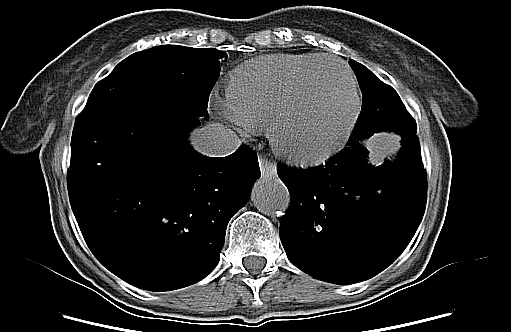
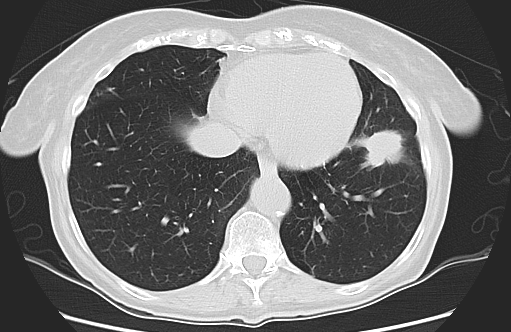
Thoracic CT, axial image, shown in a soft-tissue window and a lung window.
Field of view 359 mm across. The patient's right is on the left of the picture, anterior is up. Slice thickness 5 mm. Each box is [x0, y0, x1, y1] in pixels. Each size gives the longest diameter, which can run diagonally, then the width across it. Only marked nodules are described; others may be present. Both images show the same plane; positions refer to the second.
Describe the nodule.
A solid mass is seen in the left lung, subpleural; it measures about 35 x 30 mm on this slice.
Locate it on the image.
Location on the image: [359, 131, 404, 168].
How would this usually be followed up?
A lung mass over 3 cm is treated as cancer until proven otherwise and usually needs PET/CT and tissue sampling.